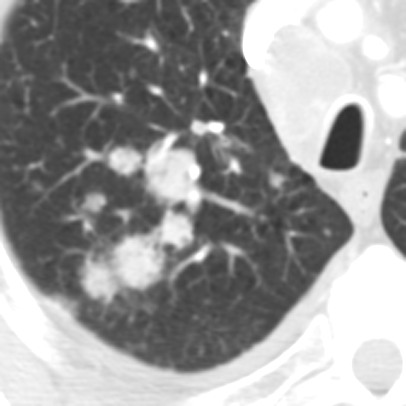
Chest CT, series of six enlarged axial images, cranial to caudal, lung window.
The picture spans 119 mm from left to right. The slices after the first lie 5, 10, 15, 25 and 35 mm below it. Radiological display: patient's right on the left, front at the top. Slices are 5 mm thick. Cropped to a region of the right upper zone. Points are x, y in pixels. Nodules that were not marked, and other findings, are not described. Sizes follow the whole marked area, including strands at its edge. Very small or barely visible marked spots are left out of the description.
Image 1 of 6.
This slice shows at least four lesions. (1) Irregular mass or group of merging nodules, 37 x 16 mm, in the right lung, close to the pleura, at (139, 261). (2) 27 x 17 mm lung nodule in the upper zone of the right lung, at (169, 175). (3) 4 mm lung nodule in the right lung, at (275, 176). (4) 3 mm lung nodule, at (327, 233).
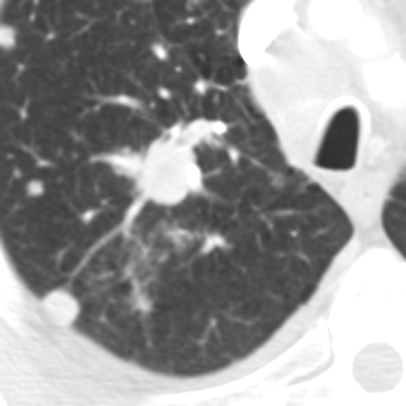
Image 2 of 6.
This slice shows at least three lesions. (1) Lung nodule, 5 mm, in the right lung, at (35, 190). (2) 12 x 11 mm lung nodule in the right lung, in contact with the chest wall pleura, at (60, 308). (3) 31 x 20 mm group of merging nodules or irregular mass in the right upper zone, at (166, 179).
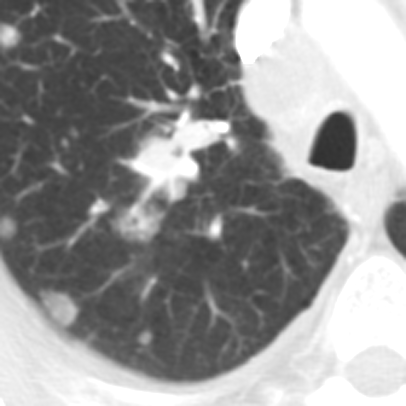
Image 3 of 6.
At least four nodules are seen on this slice. (1) 12 x 7 mm lung nodule in the right lung, in contact with the chest wall pleura, at (62, 308). (2) Cluster of touching nodules or irregular nodule, 22 x 12 mm, in the right upper lung, at (138, 228). (3) Lung nodule, 12 x 8 mm, in the right lung, surrounded by aerated lung, at (138, 286). (4) Lung nodule, 5 mm, in the right lung, close to the pleura, at (145, 340).
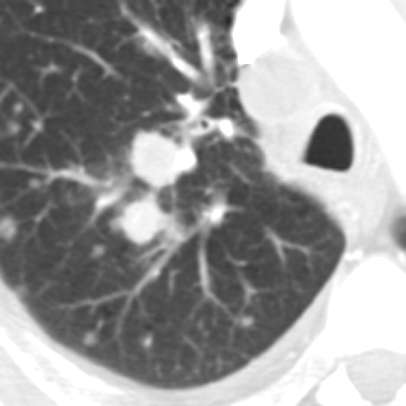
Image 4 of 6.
This slice shows at least six nodules. (1) 4 mm lung nodule in the right lung, peripheral, at (89, 340). (2) Lung nodule, 3 mm, in the right lung, away from the chest wall, at (98, 250). (3) 14 x 11 mm lung nodule in the right upper zone, at (142, 219). (4) Lung nodule, 3 mm, in the right lung, at (148, 342). (5) Lung nodule, 20 x 15 mm, in the upper zone of the right lung, at (161, 162). (6) Lung nodule, 4 mm, in the right lung, at (248, 323).
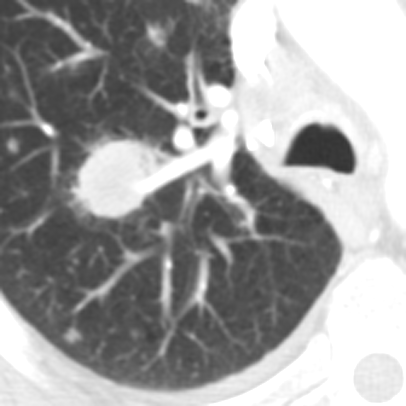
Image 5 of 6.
At least three nodules are seen on this slice. (1) 5 mm lung nodule in the right lung, surrounded by aerated lung, at (13, 145). (2) 5 mm lung nodule in the right lung, peripheral, at (75, 337). (3) 25 x 17 mm lung nodule in the right upper lung, at (113, 180).
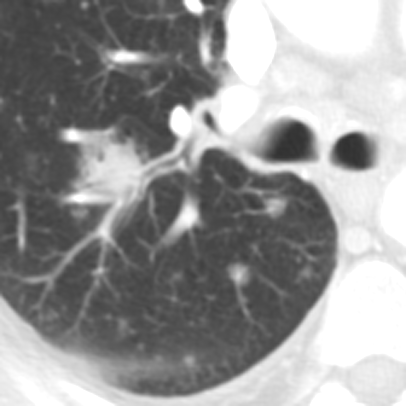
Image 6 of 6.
There are three pulmonary nodules on this slice. (1) 22 x 19 mm lung nodule in the right upper zone, at (110, 171). (2) Lung nodule, 6 mm, in the right lung, away from the chest wall, at (241, 272). (3) Lung nodule, 7 mm, in the right lung, at (276, 208).
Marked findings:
These slices show multiple lesions.